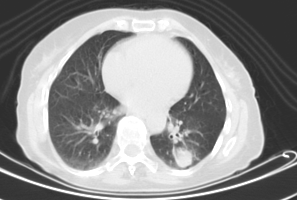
CT of the lungs, axial image, lung window (level -550, width 1400 HU).
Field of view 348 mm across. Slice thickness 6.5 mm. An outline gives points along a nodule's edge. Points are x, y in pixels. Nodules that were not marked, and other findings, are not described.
Findings: There is a solid nodule in the left lung, posteriorly, measuring about 27 x 23 mm. Its edge follows 178,147 176,150 176,160 178,165 180,167 187,167 192,164 192,152 189,149.